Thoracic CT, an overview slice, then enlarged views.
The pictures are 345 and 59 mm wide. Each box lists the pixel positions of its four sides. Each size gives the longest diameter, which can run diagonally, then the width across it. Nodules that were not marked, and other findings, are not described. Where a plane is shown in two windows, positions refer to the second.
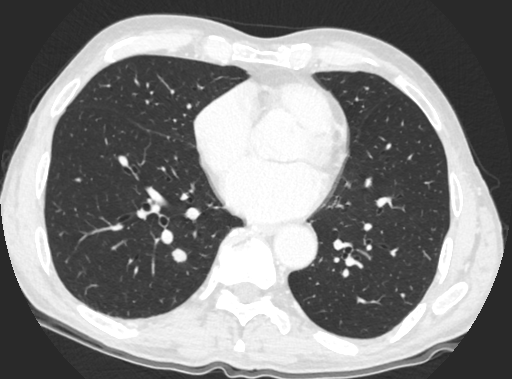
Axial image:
Solid nodule in the right lung, posterior, away from the chest wall, about 9 x 7 mm. Its bounding box is left=173, top=251, right=185, bottom=260.
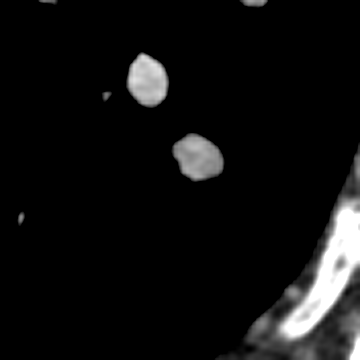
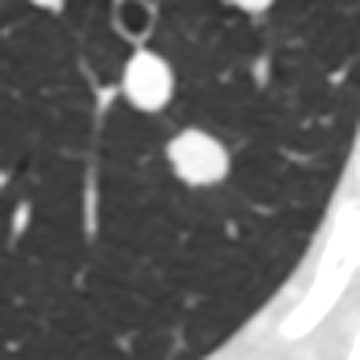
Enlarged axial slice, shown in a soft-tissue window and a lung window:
There is a solid nodule in the lung, surrounded by aerated lung, measuring about 9 x 7 mm. Its bounding box is left=172, top=139, right=224, bottom=179.
IMPRESSION: Solid nodule in the right lung, up to 9 mm on these images.